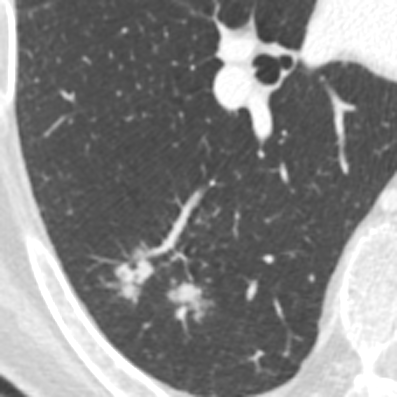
Chest CT, magnified transverse slice, lung window.
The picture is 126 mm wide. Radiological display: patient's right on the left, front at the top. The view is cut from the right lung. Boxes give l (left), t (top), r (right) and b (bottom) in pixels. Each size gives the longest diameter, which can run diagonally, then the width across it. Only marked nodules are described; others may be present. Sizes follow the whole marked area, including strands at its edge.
This slice shows two pulmonary nodules. (1) Solid nodule, 18 by 12 mm, in the right lung, within l=117, t=248, r=153, b=304. (2) 17 by 11 mm solid nodule in the right lung, within l=166, t=279, r=214, b=321.